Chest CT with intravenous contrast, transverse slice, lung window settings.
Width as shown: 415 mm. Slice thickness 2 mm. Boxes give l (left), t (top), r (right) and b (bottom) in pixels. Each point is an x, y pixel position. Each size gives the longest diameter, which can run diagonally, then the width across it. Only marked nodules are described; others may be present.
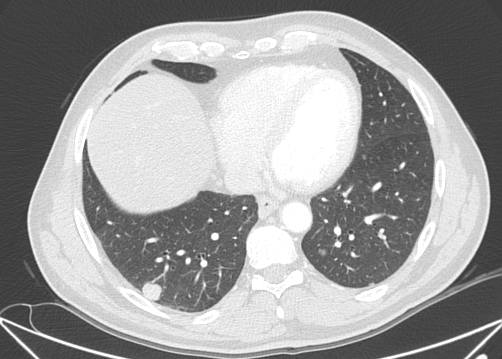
Three nodules are seen on this slice. (1) Solid pulmonary nodule, 17 x 15 mm, in the right lower lung, posteriorly, in contact with the chest wall pleura, within l=143, t=283, r=161, b=299. (2) Pulmonary nodule, 6 mm, in the left lower zone, posterior, within l=321, t=250, r=327, b=256. (3) Pulmonary nodule, 5 x 3 mm, in the left lower zone, at (364, 156).